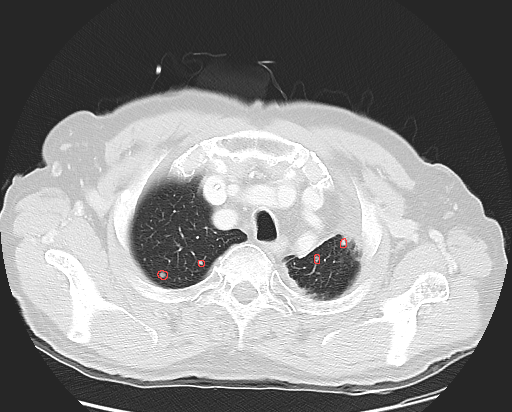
CT of the lungs, axial image, lung window (level -500, width 1500 HU).
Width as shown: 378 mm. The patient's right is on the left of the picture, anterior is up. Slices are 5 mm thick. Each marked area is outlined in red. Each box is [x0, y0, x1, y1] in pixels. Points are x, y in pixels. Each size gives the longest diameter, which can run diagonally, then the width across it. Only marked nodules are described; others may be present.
FINDINGS: Four nodules are seen on this slice. (1) Nodule, 6 mm, in the right upper zone, posterior, peripheral, within [158, 271, 166, 278]. (2) Nodule, 4 mm, in the right upper zone, posterior, at (201, 263). (3) Nodule, 6 x 4 mm, in the left lung, at (316, 257). (4) 6 x 4 mm nodule in the left lung, in contact with the chest wall pleura, at (343, 243).
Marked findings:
Four pulmonary nodules in both lungs, the largest 6 mm on this slice.